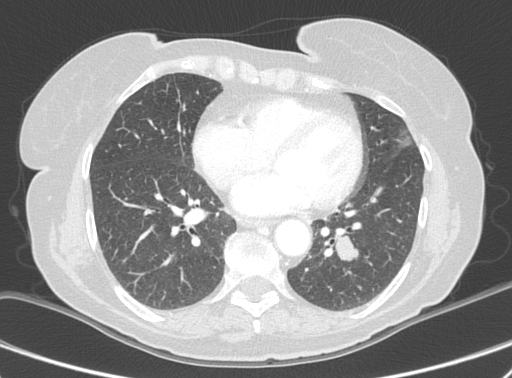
Thoracic CT, contrast-enhanced, axial slice, lung window.
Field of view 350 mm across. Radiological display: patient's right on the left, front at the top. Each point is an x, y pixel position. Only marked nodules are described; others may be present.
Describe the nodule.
There is a solid nodule in the left lung, posteriorly, surrounded by aerated lung, measuring about 1.8 x 1.5 cm.
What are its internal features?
It is dense throughout, with no ground-glass part.
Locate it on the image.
Location on the image: (346, 252).